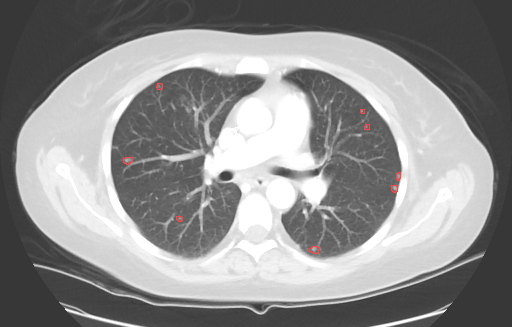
CT of the lungs, contrast-enhanced, transverse slice, lung window settings.
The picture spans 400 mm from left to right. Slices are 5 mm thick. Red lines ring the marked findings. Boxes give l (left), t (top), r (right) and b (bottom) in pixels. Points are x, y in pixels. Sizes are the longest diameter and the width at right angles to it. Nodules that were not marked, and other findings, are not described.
Eight nodules are seen on this slice. (1) 6 x 4 mm lung nodule in the right mid zone, within l=124, t=158, r=131, b=163. (2) Lung nodule, 4 mm, in the right mid lung, anterior, peripheral, at (159, 86). (3) Lung nodule, 4 mm, in the mid zone of the right lung, posteriorly, away from the chest wall, at (179, 218). (4) Lung nodule, 6 x 4 mm, in the left mid zone, posteriorly, peripheral, within l=310, t=247, r=318, b=252. (5) Lung nodule, 3 mm, in the mid zone of the left lung, anteriorly, close to the pleura, at (362, 111). (6) Lung nodule, 4 mm, in the left mid lung, at (367, 126). (7) Lung nodule, 5 mm, in the mid zone of the left lung, abutting the pleura, at (394, 188). (8) 5 x 2 mm lung nodule in the left mid lung, in contact with the chest wall pleura, at (398, 175).